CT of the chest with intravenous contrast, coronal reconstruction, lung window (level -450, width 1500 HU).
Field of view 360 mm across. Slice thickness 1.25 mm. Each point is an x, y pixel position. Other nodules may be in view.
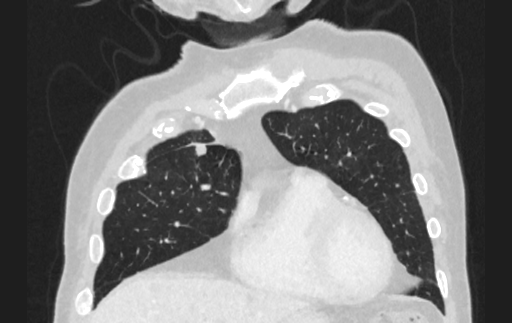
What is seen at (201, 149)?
Round solid lung nodule in the right lung, about 9 mm. It is of uniform soft-tissue density and hides the vessels within it.